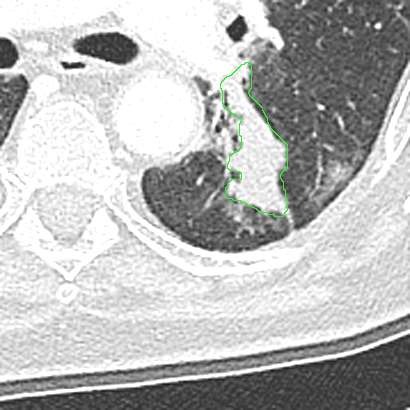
Thoracic CT, magnified transverse slice, lung window.
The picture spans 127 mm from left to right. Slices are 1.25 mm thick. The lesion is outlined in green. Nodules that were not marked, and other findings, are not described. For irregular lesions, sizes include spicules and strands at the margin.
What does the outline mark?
A solid mass is seen in the lung, abutting the mediastinal or hilar structures; it measures about 4.8 x 2.1 cm on this slice.